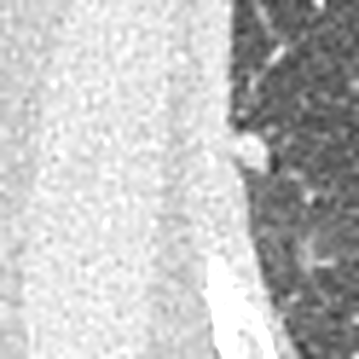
CT of the chest, targeted transverse slice, lung window (level -600, width 1600 HU).
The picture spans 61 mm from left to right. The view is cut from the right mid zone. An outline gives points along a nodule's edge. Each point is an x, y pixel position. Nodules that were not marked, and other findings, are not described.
There is a solid nodule in the right mid zone, measuring about 0.8 x 0.5 cm. Outline: 248,133 243,138 244,165 265,176 271,169 271,148 259,135.